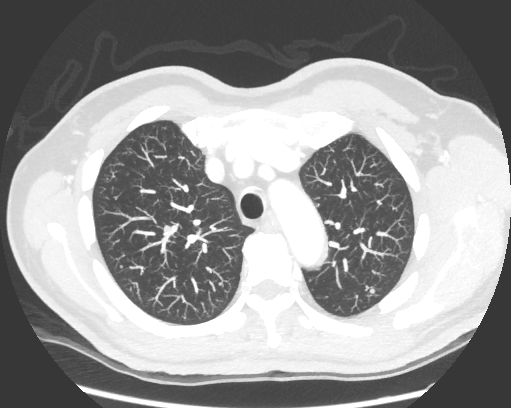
Chest CT, axial MIP over 9 mm, lung window settings.
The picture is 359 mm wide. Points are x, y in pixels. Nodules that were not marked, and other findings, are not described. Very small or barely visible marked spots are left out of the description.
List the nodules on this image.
This projection shows at least two nodules. (1) Solid lesion, 0.9 x 0.9 cm, in the right upper zone, at (169, 230). (2) 0.5 x 0.5 cm nodule in the left upper lung, posteriorly, at (372, 291).